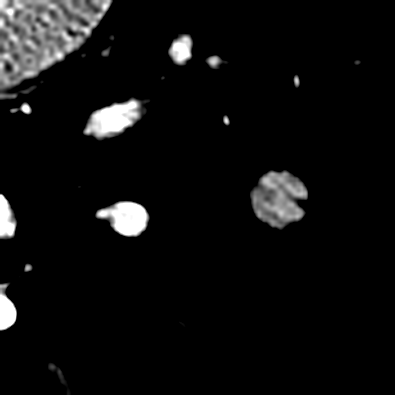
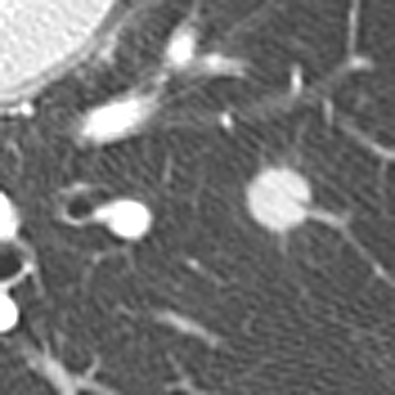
Chest CT, axial image, magnified, shown in a soft-tissue window and a lung window.
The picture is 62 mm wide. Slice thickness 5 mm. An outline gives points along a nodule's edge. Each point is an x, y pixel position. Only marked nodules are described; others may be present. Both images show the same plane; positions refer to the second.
FINDINGS: A solid nodule is seen in the lung, away from the chest wall; it measures about 1.1 x 1.0 cm on this slice. It is dense throughout, with no ground-glass part. Its outline runs through 267,171 247,186 247,203 270,236 292,237 309,215 309,183 289,171.
Summary: 1.1 cm solid nodule in the lung.